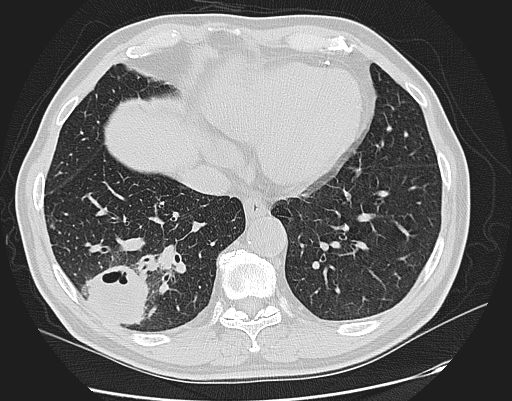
CT of the lungs without contrast, six axial slices from top to bottom, lung window settings.
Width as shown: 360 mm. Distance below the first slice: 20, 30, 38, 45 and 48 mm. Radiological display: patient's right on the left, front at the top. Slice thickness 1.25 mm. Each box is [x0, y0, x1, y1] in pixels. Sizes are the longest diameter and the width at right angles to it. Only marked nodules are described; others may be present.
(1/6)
This slice shows a solid mass of about 48 x 41 mm in the right lower lobe, posteriorly, against the costal pleura. Its bounding box is [83, 266, 147, 324].
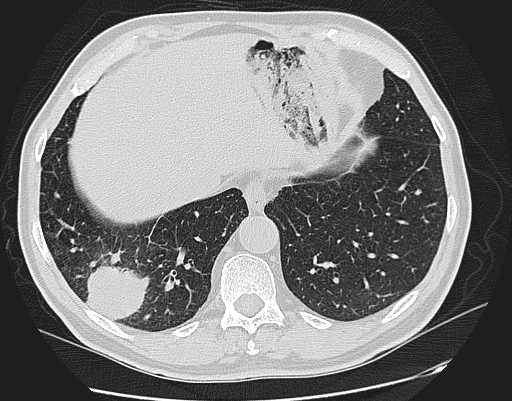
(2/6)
There is a solid mass in the right lower lobe, posterior, measuring about 48 x 45 mm. Position: [86, 253, 149, 320].
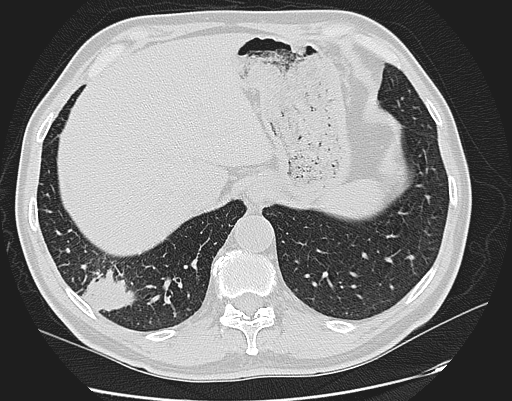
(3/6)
A solid mass is seen in the right lower lobe, posterior; it measures about 38 x 31 mm on this slice. It is larger on the slices above. Its bounding box is [82, 269, 135, 312].
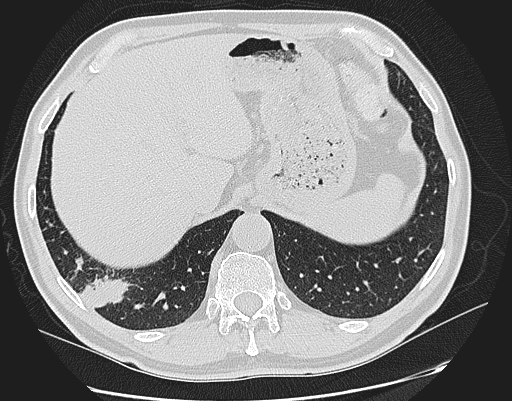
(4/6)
There are two pulmonary lesions on this slice. (1) 6 mm solid nodule in the right lower lobe, within [76, 258, 83, 265]. (2) Solid mass, 37 x 21 mm, in the right lower lobe, posterior, within [78, 279, 129, 309].
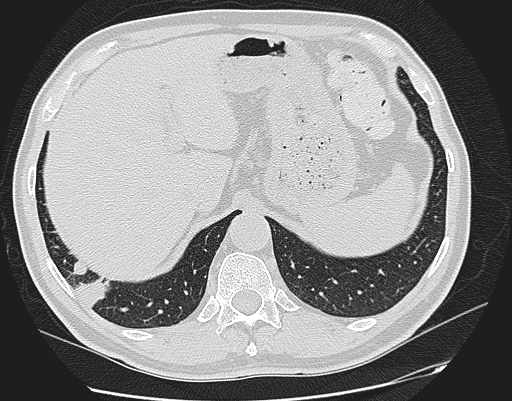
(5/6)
Two nodules are seen on this slice. (1) Solid nodule, 10 x 10 mm, in the right lower lobe, within [74, 263, 87, 276]. (2) 25 x 21 mm solid mass in the right lower lobe, posteriorly, within [74, 277, 109, 308].
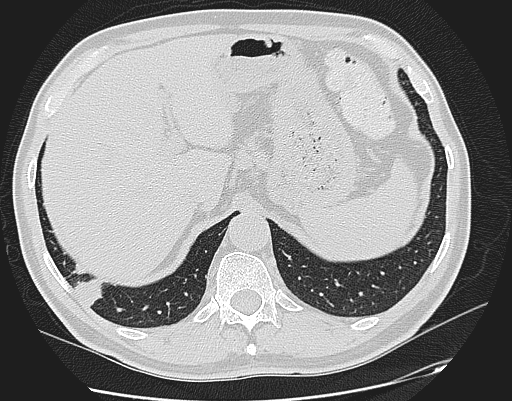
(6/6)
This slice shows two pulmonary nodules. (1) 10 x 6 mm solid nodule in the right lower lobe, within [75, 265, 87, 274]. (2) Solid mass, 24 x 20 mm, in the right lower lobe, posteriorly, within [72, 277, 105, 306].
Summary: Two lesions are seen on these slices in the right lung.